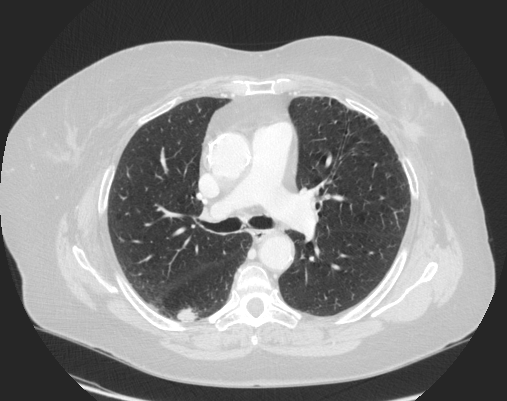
Thoracic CT, contrast-enhanced, transverse slice, lung window (level -500, width 1500 HU).
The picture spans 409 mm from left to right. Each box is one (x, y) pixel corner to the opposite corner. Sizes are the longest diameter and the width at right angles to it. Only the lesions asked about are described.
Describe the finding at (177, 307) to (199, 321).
Nodule in the right lung, posterior, about 18 by 12 mm.